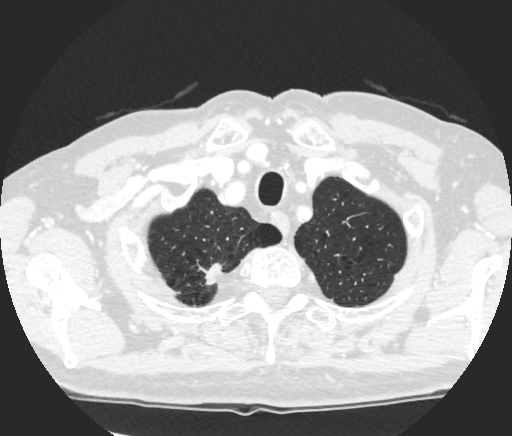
CT of the chest, axial image, lung window.
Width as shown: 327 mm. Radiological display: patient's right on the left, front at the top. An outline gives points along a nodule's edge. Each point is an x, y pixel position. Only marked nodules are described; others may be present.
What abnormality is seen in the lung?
Solid pulmonary nodule in the right upper lobe, posterior, about 15 x 10 mm.
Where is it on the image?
Its outline runs through 218,264 215,264 207,272 207,284 211,285 216,283 216,278 223,274 220,270 221,266.